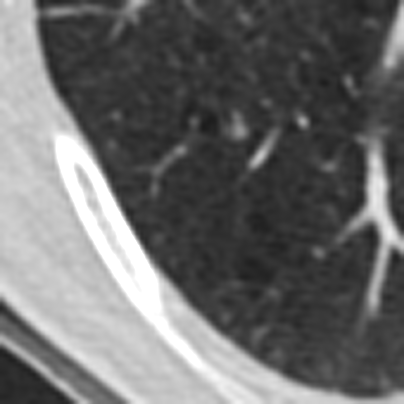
CT of the chest, targeted transverse slice, lung window.
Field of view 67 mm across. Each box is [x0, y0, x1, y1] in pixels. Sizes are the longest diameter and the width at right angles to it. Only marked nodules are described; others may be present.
FINDINGS: This slice shows a nodule of about 5 mm in the lung. It is larger on the slices above. It lies within [228, 111, 251, 142].